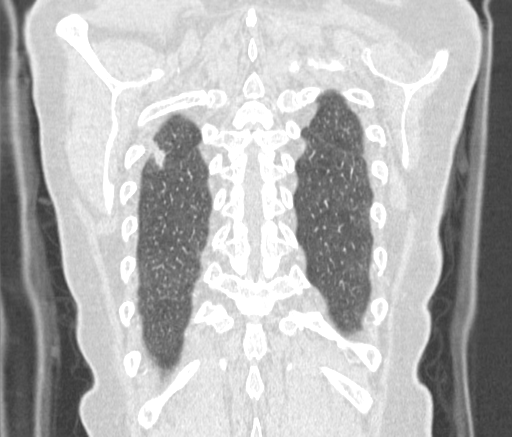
CT of the lungs, coronal reconstruction, lung window (level -600, width 1600 HU).
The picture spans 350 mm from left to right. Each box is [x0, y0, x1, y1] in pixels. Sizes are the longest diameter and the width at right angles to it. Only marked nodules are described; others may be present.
FINDINGS: Lobulated or irregular solid nodule in the right lung, about 18 by 11 mm. It is dense throughout, with no ground-glass part. Position: [148, 143, 165, 167].
IMPRESSION: Right lung: solid nodule, 18 mm.